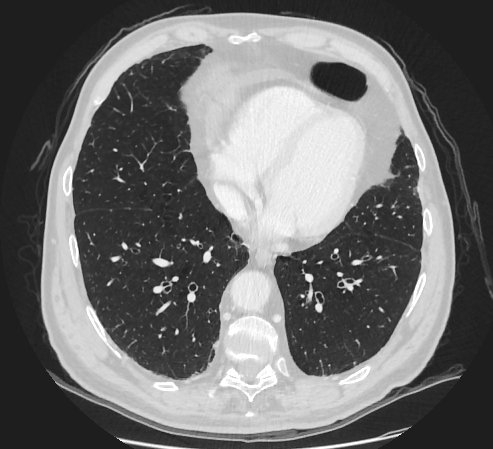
CT of the chest with intravenous contrast, axial image, lung window settings.
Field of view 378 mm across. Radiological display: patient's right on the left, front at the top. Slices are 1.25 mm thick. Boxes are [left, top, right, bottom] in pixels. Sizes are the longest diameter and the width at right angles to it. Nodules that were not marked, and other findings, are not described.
Nodule in the lower zone of the right lung, posterior, about 10 by 5 mm. Its bounding box is [212, 340, 218, 353].